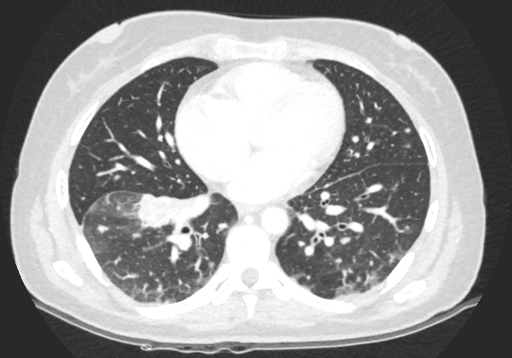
Chest CT, transverse slice, lung window (level -550, width 1400 HU).
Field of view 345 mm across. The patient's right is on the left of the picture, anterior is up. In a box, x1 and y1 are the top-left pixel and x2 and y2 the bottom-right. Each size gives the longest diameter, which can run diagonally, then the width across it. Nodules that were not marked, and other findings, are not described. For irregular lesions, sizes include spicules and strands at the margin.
- Findings: This slice shows at least seven lesions. (1) 6 mm pulmonary nodule in the right lower lung, close to the pleura, within x1=97 y1=225 x2=104 y2=232. (2) 5 mm pulmonary nodule in the lower zone of the right lung, within x1=114 y1=175 x2=120 y2=180. (3) 48 x 24 mm group of merging nodules or irregular mass in the right lower lobe, within x1=138 y1=195 x2=205 y2=228. (4) Pulmonary nodule, 5 mm, in the right lower zone, posterior, within x1=209 y1=263 x2=215 y2=269. (5) Pulmonary nodule, 5 mm, in the left lower zone, posterior, within x1=335 y1=258 x2=342 y2=262. (6) 9 x 6 mm pulmonary nodule in the left lung, posterior, away from the chest wall, within x1=339 y1=237 x2=351 y2=245. (7) Pulmonary nodule, 5 mm, in the left lower lung, within x1=405 y1=127 x2=411 y2=133.
- Impression: Multiple pulmonary lesions in both lungs, up to 48 mm here.